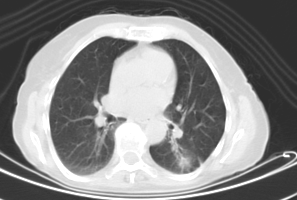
CT of the chest without contrast, transverse slice, lung window.
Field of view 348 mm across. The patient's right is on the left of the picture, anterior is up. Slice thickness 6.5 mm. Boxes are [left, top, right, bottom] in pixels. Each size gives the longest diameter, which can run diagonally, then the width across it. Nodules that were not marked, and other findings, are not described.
Description: Two nodules are seen on this slice. (1) 14 x 9 mm solid pulmonary nodule in the left lung, posteriorly, within [171, 143, 178, 154]. (2) 20 x 16 mm solid pulmonary nodule in the left lung, posteriorly, within [178, 156, 193, 170].
Impression: Two pulmonary nodules in the left lung, the largest 20 mm on this slice.